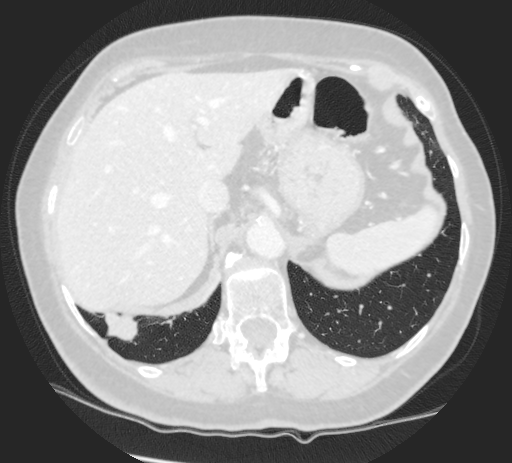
CT of the chest, contrast-enhanced, transverse slice, lung window (level -500, width 1500 HU).
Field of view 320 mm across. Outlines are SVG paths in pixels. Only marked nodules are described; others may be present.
Findings: This slice shows a solid lung nodule of about 25 x 22 mm in the basal zone of the right lung. Outline: M106 313L105 321L108 325L106 337H117L123 341L129 343L132 342L133 338L138 332V324L133 318L134 315H119L112 312Z.